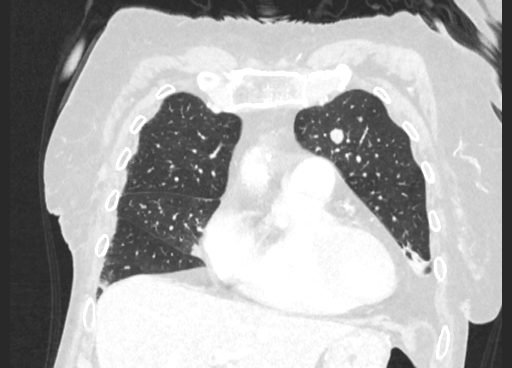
CT of the chest, contrast-enhanced, coronal reformat, lung window (level -550, width 1400 HU).
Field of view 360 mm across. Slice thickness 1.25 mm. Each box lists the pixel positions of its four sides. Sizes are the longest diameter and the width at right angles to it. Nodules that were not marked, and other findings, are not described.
Description: There is a solid nodule in the left upper lobe, measuring about 11 x 10 mm. It is of uniform soft-tissue density and hides the vessels within it. It lies within left=331, top=129, right=343, bottom=143.
Summary: Left upper lobe: solid nodule, 11 mm.